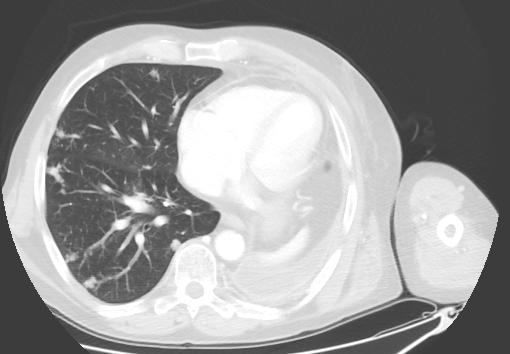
Thoracic CT, contrast-enhanced, transverse slice, lung window.
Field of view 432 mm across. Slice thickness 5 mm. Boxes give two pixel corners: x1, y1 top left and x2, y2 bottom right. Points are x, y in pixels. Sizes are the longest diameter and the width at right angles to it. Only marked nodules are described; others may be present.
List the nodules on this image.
There are seven pulmonary nodules on this slice. (1) Pulmonary nodule, 15 by 9 mm, in the right lung, within x1=49 y1=167 x2=61 y2=181. (2) Pulmonary nodule, 8 by 6 mm, in the right lung, within x1=57 y1=131 x2=64 y2=138. (3) Pulmonary nodule, 5 mm, in the right lung, at (64, 192). (4) Solid pulmonary nodule, 12 by 8 mm, in the right lung, posterior, within x1=66 y1=254 x2=78 y2=262. (5) 12 by 10 mm pulmonary nodule in the right lung, posterior, abutting the pleura, within x1=84 y1=277 x2=96 y2=288. (6) Pulmonary nodule, 7 mm, anteriorly, within x1=150 y1=70 x2=158 y2=78. (7) 11 by 7 mm pulmonary nodule, posterior, within x1=172 y1=240 x2=180 y2=251.